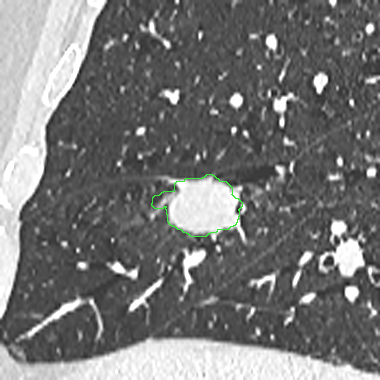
Thoracic CT, magnified sagittal reformatted image, lung window.
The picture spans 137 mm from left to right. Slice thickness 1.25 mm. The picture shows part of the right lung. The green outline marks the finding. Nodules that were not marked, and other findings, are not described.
{"findings": "Solid mass in the right lung, about 3.2 x 2.1 cm.", "appearance": "It is dense throughout, with no ground-glass part."}